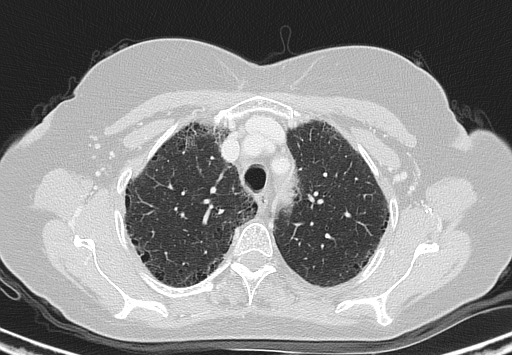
CT of the chest, contrast-enhanced, seven axial slices from top to bottom, lung window.
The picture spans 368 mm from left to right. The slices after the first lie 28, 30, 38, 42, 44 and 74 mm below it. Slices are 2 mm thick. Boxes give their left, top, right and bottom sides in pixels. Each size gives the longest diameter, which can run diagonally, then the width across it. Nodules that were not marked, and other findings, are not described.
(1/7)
No nodule is marked on this slice.
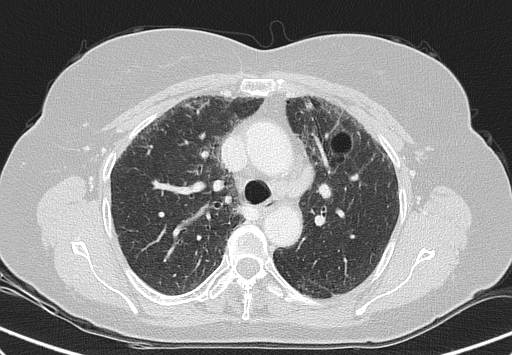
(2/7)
A solid pulmonary nodule is seen in the left lung, anteriorly; it measures about 6 mm on this slice. This slice passes near its upper edge. Its bounding box is left=306, top=103, right=313, bottom=110.
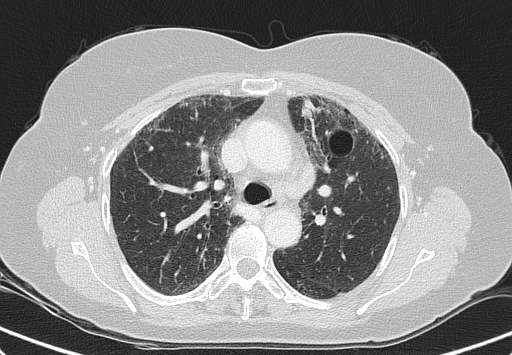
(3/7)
At this level it is about 16 by 14 mm. This slice passes near its upper edge. Location on the image: left=302, top=100, right=322, bottom=118.
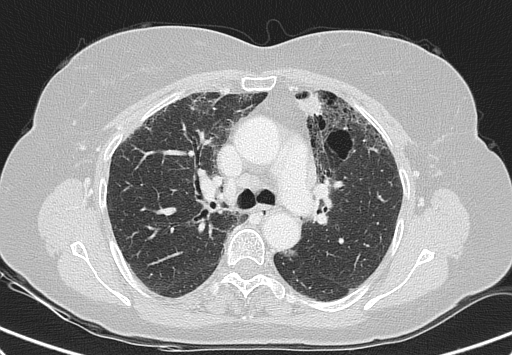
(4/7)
It measures about 20 by 18 mm on this slice. It is dense throughout, with no ground-glass part. It lies within left=298, top=91, right=324, bottom=117.
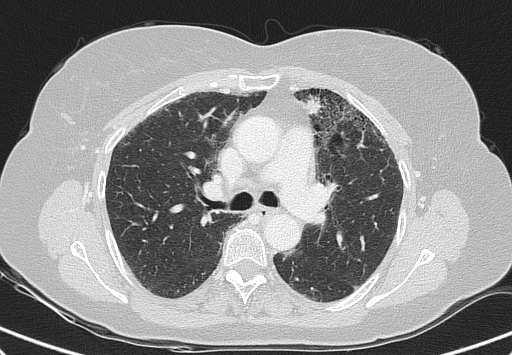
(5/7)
About 16 by 12 mm here. Its bounding box is left=306, top=93, right=322, bottom=114.
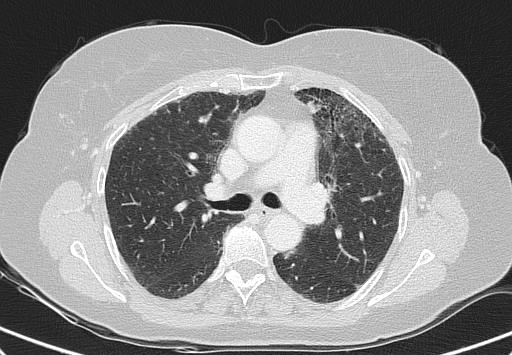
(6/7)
The pulmonary nodule measures about 11 by 9 mm here. It is larger on the slices above. Its bounding box is left=307, top=101, right=322, bottom=113.
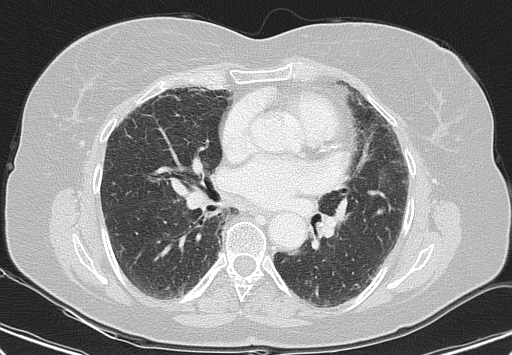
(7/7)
No marked nodule on this slice.
Summary: Solid pulmonary nodule in the left lung, up to 20 mm on these images.